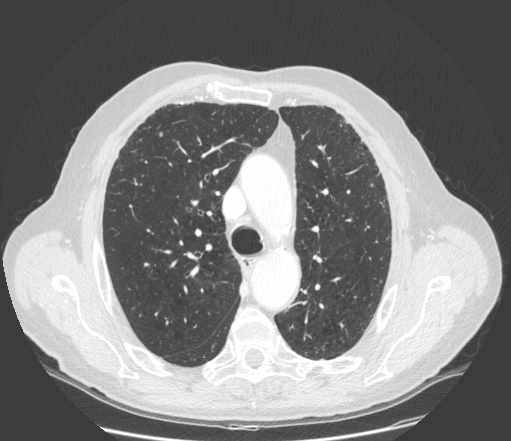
CT of the chest, contrast-enhanced, series of six axial images, cranial to caudal, lung window.
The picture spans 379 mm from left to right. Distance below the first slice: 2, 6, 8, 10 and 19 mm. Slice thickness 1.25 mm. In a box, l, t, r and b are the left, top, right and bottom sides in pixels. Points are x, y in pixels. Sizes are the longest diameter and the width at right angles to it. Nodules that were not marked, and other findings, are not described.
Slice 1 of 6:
A nodule is seen in the right upper lobe, anterior; it measures about 5 by 3 mm on this slice. This slice passes near its upper edge. Location on the image: (161, 134).
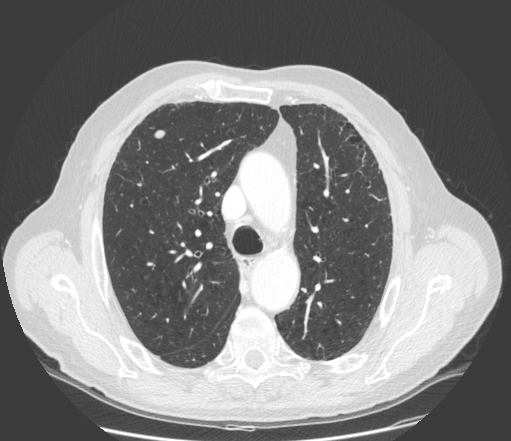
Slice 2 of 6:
A nodule is seen in the right upper lobe, anterior; it measures about 9 by 7 mm on this slice. Location on the image: l=155, t=130, r=165, b=139.
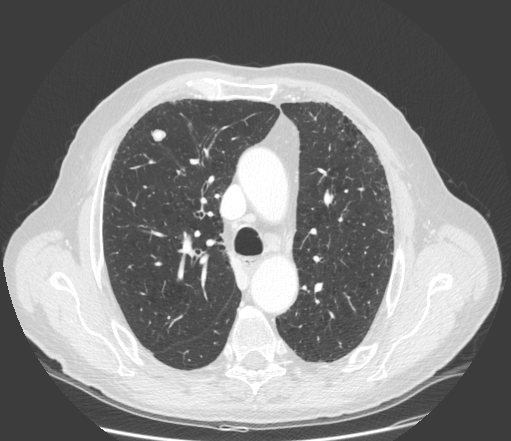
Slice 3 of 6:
Rounded nodule in the right upper lobe, anterior, about 11 by 10 mm. Its bounding box is l=152, t=129, r=166, b=141.
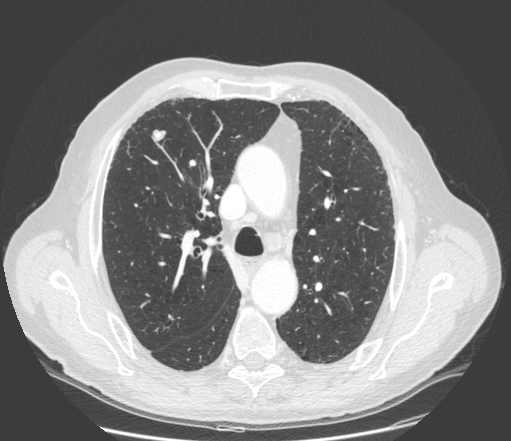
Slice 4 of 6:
This slice shows a nodule of about 10 by 10 mm in the right upper lobe, anterior. Its bounding box is l=153, t=129, r=166, b=141.
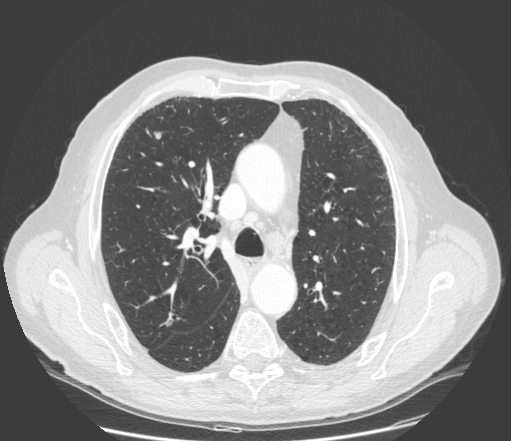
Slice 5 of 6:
Nodule in the right upper lobe, anterior, about 7 mm. It is larger on the slices above. Its bounding box is l=154, t=132, r=162, b=139.
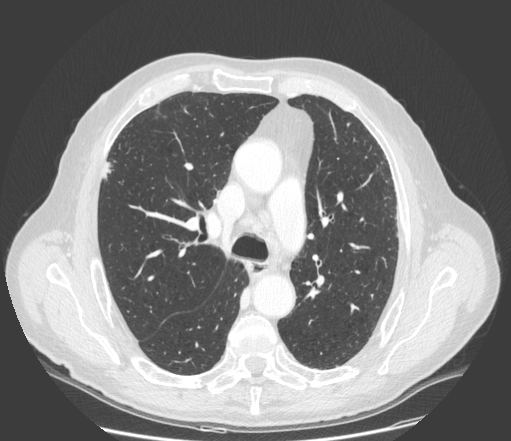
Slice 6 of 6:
Lesion in the right lung, anteriorly, about 15 by 7 mm. Location on the image: l=102, t=162, r=113, b=181.
IMPRESSION: These slices show two nodules in the right lung.